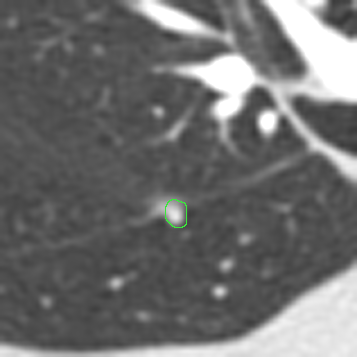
CT of the chest, magnified axial slice, lung window.
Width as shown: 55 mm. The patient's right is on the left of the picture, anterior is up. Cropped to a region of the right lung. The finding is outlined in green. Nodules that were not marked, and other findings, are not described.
This slice shows a pulmonary nodule of about 0.4 x 0.3 cm in the right lung, away from the chest wall.